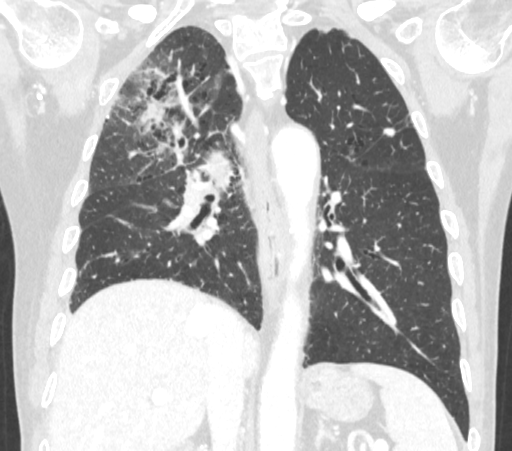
Thoracic CT, contrast-enhanced, coronal reconstruction, lung window (level -600, width 1600 HU).
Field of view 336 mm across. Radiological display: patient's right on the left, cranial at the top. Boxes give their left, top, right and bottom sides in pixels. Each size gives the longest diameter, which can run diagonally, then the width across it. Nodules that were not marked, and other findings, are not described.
On this image: Solid nodule in the left upper lobe, about 0.6 x 0.6 cm. It is of uniform soft-tissue density and hides the vessels within it. It lies within left=385, top=128, right=394, bottom=136.